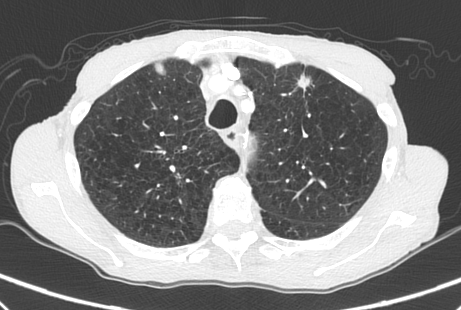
CT of the lungs, axial slice, lung window settings.
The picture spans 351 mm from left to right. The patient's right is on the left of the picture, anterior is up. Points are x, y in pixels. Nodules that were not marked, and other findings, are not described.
Findings: A solid nodule is seen in the left upper lobe, anterior; it measures about 15 x 10 mm on this slice. Location on the image: (304, 82).